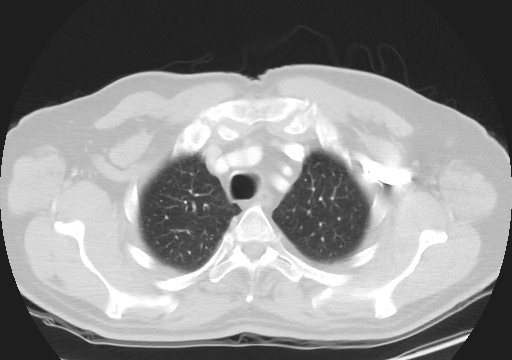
Chest CT, contrast-enhanced, four axial slices from top to bottom, lung window settings.
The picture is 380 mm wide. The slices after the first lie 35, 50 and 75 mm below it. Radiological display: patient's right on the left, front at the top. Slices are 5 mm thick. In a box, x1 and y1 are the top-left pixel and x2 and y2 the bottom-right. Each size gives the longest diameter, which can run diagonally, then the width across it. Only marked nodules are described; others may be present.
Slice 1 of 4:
No nodule is recorded at this level.
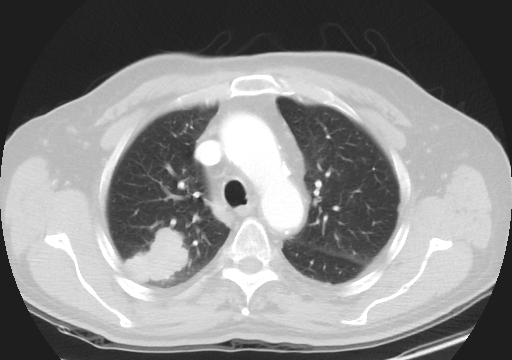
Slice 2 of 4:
This slice shows a solid mass of about 5.2 x 3.5 cm in the right upper zone, posterior, against the costal pleura. It is of uniform soft-tissue density and hides the vessels within it. Location on the image: x1=124 y1=227 x2=189 y2=283.
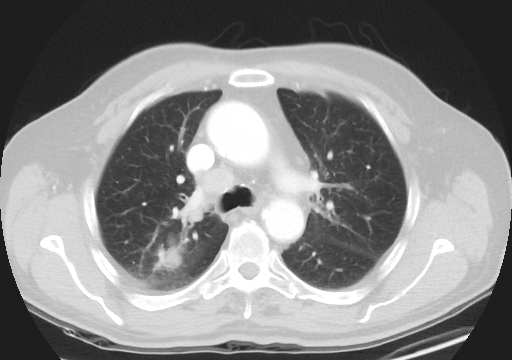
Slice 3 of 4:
At this level it is about 3.4 x 2.2 cm. It lies within x1=151 y1=233 x2=188 y2=272.
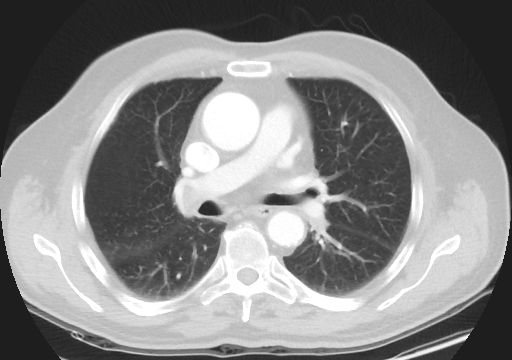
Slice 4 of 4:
No nodule is marked on this slice.
IMPRESSION: Solid mass in the upper zone of the right lung, up to 5.2 cm on these images.